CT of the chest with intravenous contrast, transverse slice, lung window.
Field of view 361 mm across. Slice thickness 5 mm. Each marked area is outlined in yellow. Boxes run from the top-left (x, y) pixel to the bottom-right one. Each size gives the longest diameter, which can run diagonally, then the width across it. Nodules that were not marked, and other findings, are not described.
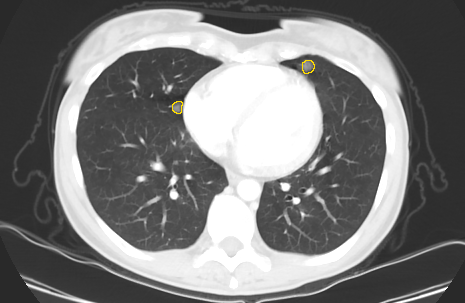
On this image: This slice shows two pulmonary nodules. (1) Nodule, 8 mm, in the right lower zone, within (173, 102) to (181, 112). (2) 10 x 9 mm nodule in the left lower zone, anterior, within (303, 61) to (313, 72).
Summary: Multiple pulmonary nodules in both lungs, up to 10 mm here.